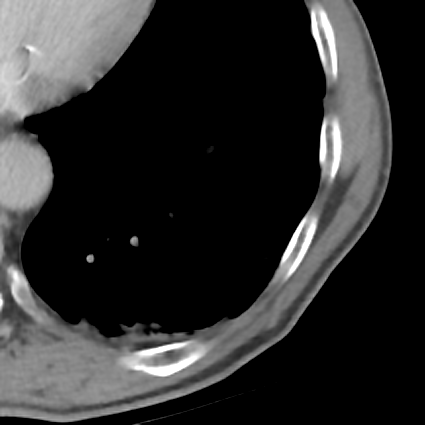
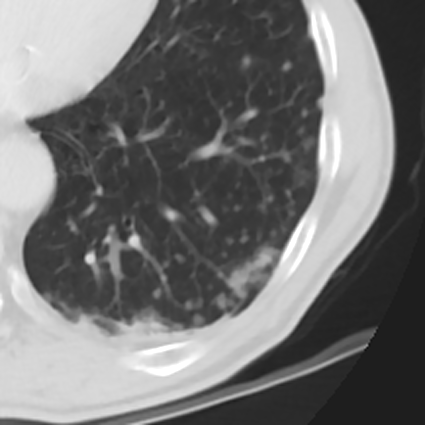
Chest CT, axial slice, magnified, mediastinal window, then lung window.
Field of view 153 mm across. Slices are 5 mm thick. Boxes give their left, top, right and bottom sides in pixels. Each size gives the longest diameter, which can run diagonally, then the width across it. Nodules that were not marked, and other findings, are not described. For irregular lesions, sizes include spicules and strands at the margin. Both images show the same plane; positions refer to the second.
At least four lesions are seen on this slice. (1) 7.6 x 2.0 cm elongated opacity, abutting the pleura, within left=78, top=245, right=277, bottom=338. (2) Nodule, 0.4 x 0.3 cm, away from the chest wall, within left=243, top=53, right=252, bottom=63. (3) Nodule, 0.5 x 0.4 cm, subpleural, within left=281, top=62, right=293, bottom=75. (4) 0.6 x 0.3 cm nodule, in contact with the chest wall pleura, within left=317, top=96, right=324, bottom=112.